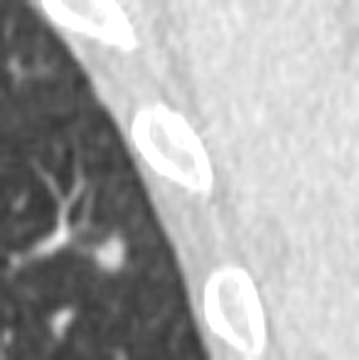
Chest CT, coronal reconstruction, magnified, lung window (level -500, width 1500 HU).
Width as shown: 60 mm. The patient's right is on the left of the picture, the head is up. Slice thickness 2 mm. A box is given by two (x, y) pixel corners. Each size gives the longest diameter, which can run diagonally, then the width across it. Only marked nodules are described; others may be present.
A solid nodule is seen in the lung; it measures about 0.5 x 0.5 cm on this plane. Location on the image: (98, 240)-(128, 269).